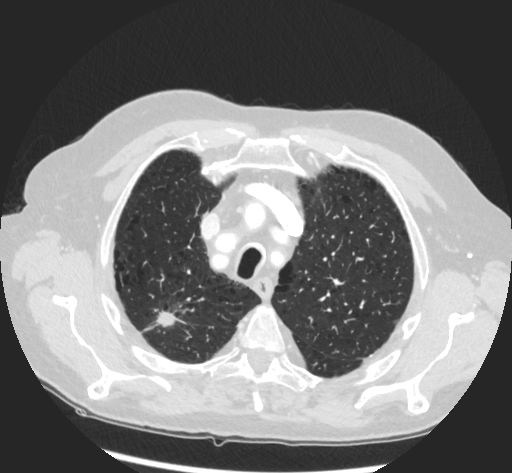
Chest CT with intravenous contrast, axial image, lung window.
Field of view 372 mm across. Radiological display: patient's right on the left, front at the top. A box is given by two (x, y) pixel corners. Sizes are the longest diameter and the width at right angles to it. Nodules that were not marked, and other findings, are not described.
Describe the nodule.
There is a solid nodule in the right upper lobe, posterior, measuring about 1.3 x 1.0 cm.
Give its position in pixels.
It lies within (158, 312)-(175, 325).